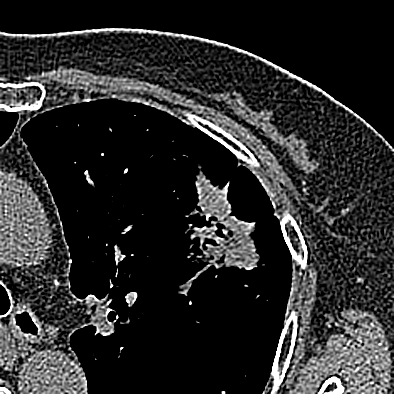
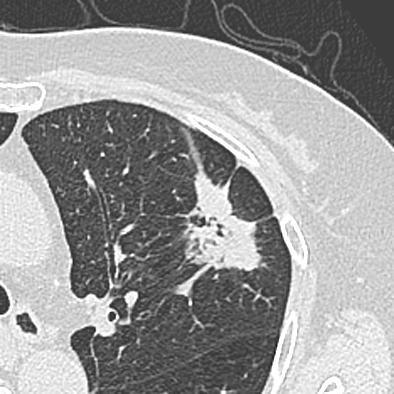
Chest CT, magnified transverse slice, shown in a soft-tissue window and a lung window.
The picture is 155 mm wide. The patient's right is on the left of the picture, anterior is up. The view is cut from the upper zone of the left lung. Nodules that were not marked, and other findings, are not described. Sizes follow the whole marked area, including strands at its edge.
Description: An irregularly shaped solid mass is seen in the upper zone of the left lung; it measures about 46 by 30 mm on this slice.
Summary: Solid mass in the left upper zone, 46 mm.